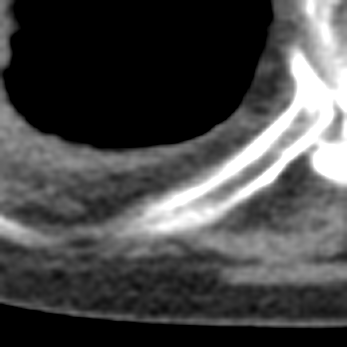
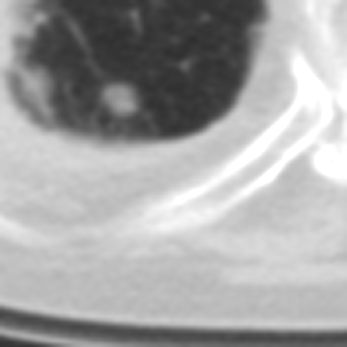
Thoracic CT, enlarged axial slice, mediastinal window, then lung window.
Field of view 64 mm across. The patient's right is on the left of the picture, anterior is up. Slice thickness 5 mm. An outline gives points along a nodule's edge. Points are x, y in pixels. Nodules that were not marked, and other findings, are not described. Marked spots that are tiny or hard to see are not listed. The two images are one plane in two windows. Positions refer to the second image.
{"findings": "This slice shows a nodule of about 8 x 6 mm in the lung, peripheral.", "appearance": "Distance to the pleura is about 4 mm.", "position": "(103, 88) (103, 104) (116, 117) (137, 115) (133, 88) (119, 79).", "impression": "Nodule in the lung, mean diameter 7 mm."}